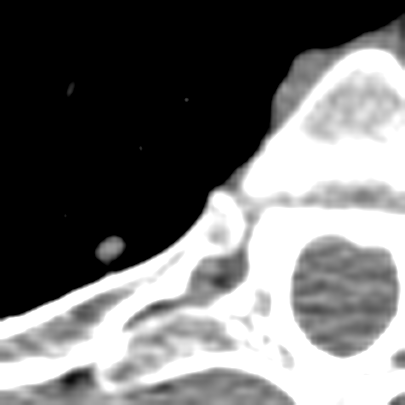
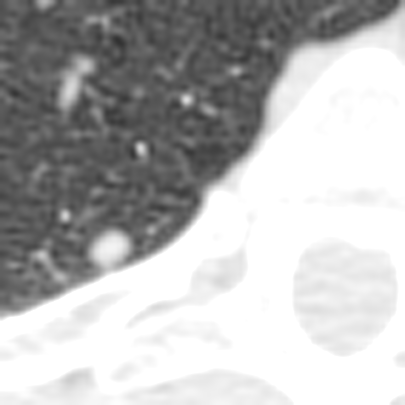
CT of the chest, multiplanar views of a nodule.
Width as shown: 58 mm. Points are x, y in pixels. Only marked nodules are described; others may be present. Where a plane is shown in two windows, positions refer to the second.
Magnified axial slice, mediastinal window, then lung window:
A solid nodule is seen in the lung; it measures about 7 x 5 mm on this slice. It is dense throughout, with no ground-glass part. Location on the image: (113, 251).
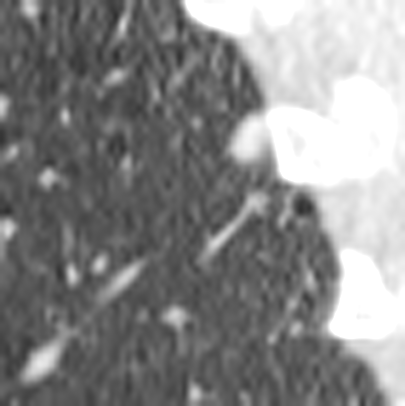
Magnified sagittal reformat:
There is a solid nodule in the lung, measuring about 7 mm. Location on the image: (254, 138).
Impression: Solid nodule in the lung. It is 7 x 5 mm at its widest and spans 7 mm craniocaudally.